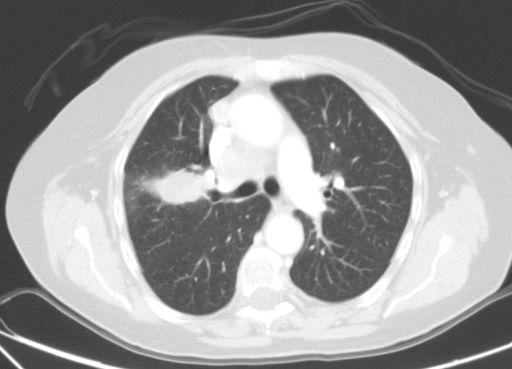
Thoracic CT with intravenous contrast, transverse slice, lung window.
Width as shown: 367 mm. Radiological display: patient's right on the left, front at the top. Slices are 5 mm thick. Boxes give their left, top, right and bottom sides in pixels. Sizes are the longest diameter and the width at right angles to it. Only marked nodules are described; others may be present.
{"findings": "There is a solid mass in the right mid zone, in contact with the chest wall pleura, measuring about 42 by 24 mm.", "appearance": "It is dense throughout, with no ground-glass part.", "position": "left=153, top=170, right=211, bottom=203."}